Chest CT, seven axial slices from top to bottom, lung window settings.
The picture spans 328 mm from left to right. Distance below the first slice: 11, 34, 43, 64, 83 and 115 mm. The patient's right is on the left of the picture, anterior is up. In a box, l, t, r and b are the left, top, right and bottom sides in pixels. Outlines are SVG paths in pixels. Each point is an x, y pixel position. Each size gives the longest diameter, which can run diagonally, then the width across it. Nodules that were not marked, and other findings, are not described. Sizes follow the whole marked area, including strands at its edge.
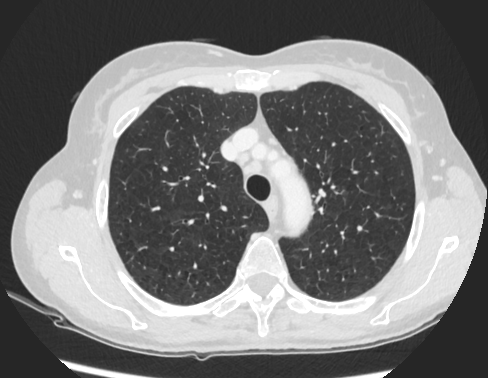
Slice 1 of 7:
No nodule is recorded at this level.
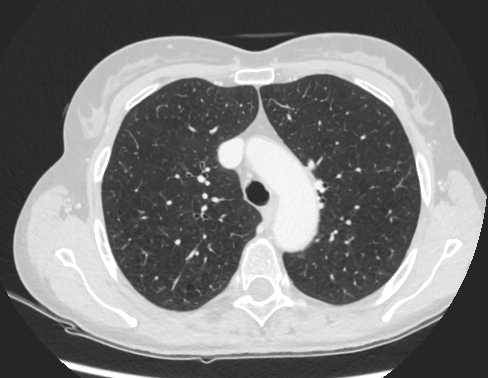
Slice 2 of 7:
No marked nodule on this slice.
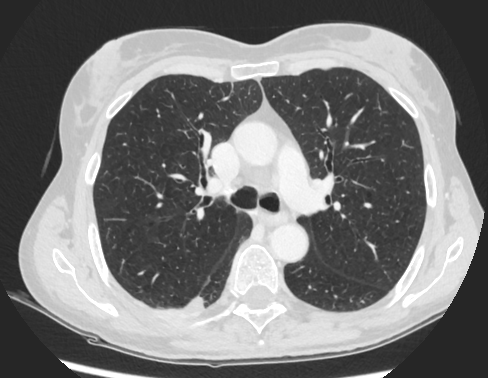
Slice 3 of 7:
There are two pulmonary lesions on this slice. (1) 3.3 x 1.3 cm mass in the right mid lung, posteriorly, within l=156, t=296, r=204, b=316. (2) 0.4 x 0.2 cm nodule in the left lung, posteriorly, at (362, 301).
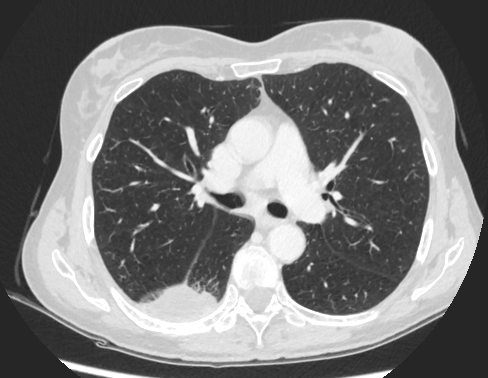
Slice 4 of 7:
Mass in the right mid lung, posteriorly, about 5.4 x 2.7 cm. Its bounding box is l=138, t=282, r=218, b=321.
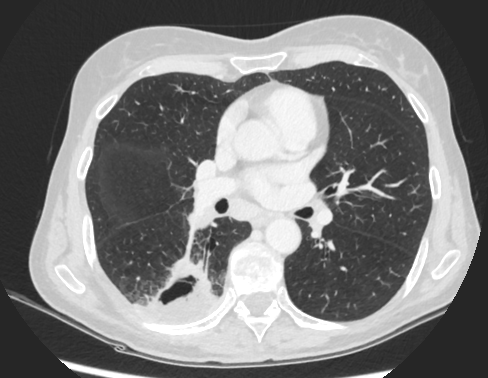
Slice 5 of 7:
Irregular cavitating mass in the right mid zone, posterior, about 7.0 x 5.0 cm. It contains an air-filled cavity. Its outline runs through M194 228L189 233L185 255L171 267L160 288L132 304L144 318L185 323L204 315L220 296L214 293L207 275L208 253L195 262L189 257Z.
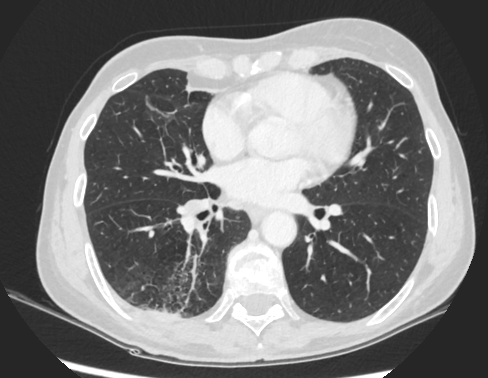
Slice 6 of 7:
There are two pulmonary lesions on this slice. (1) Solid nodule, 0.4 x 0.3 cm, in the right lung, posterior, at (143, 287). (2) Elongated, band-like lesion, 3.1 x 0.9 cm, in the right mid lung, posterior, within l=140, t=305, r=184, b=320.
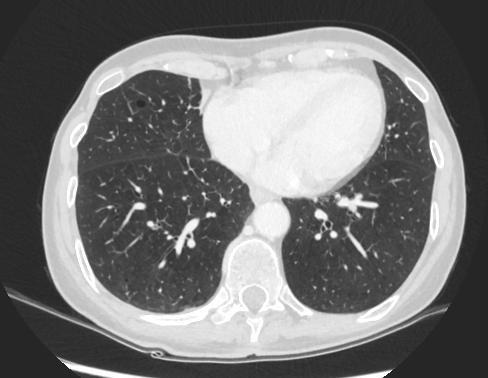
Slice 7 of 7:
No marked nodule on this slice.
Summary: Three lesions are seen on these slices in both lungs.